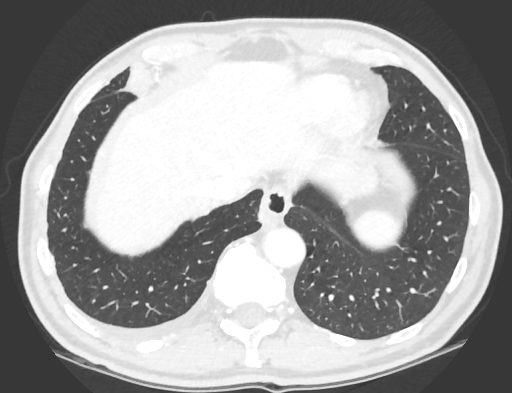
CT of the lungs, contrast-enhanced, axial slice, lung window settings.
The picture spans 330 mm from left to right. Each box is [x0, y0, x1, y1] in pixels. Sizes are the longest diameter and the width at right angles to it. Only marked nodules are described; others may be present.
On this image: This slice shows a solid nodule of about 24 by 17 mm in the lower zone of the right lung, anterior. Location on the image: [125, 61, 150, 97].